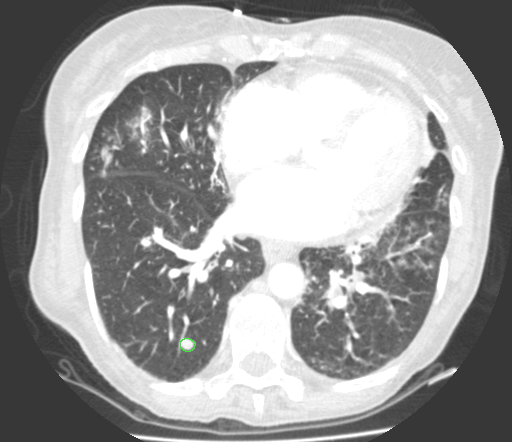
Thoracic CT, axial slice, lung window.
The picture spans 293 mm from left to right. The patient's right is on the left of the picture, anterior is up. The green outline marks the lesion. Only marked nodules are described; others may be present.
There is a round solid nodule in the right lung, posteriorly, measuring about 0.8 x 0.7 cm. It is of uniform soft-tissue density and hides the vessels within it.